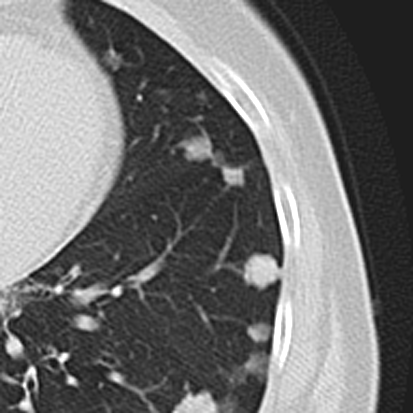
CT of the lungs, magnified transverse slice, lung window settings.
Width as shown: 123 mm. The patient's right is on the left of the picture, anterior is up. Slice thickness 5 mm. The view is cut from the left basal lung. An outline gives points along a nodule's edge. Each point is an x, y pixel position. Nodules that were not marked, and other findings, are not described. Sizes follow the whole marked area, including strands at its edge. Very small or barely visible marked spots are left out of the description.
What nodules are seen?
This slice shows at least four nodules. (1) Nodule, 6 mm, in the left lung, outline 112,49 102,62 115,72 122,64 122,56. (2) 23 x 10 mm irregular nodule or cluster of touching nodules in the left basal zone, outline 184,141 186,160 219,164 219,174 227,185 244,188 244,170 225,168 225,154 219,148 212,148 209,136 192,136. (3) Nodule, 7 mm, in the left lung, in contact with the chest wall pleura, outline 252,327 255,339 264,342 272,336 270,325. (4) Nodule, 11 x 10 mm, in the left lung, outline 255,256 247,266 247,281 254,289 266,289 278,279 281,266 271,256.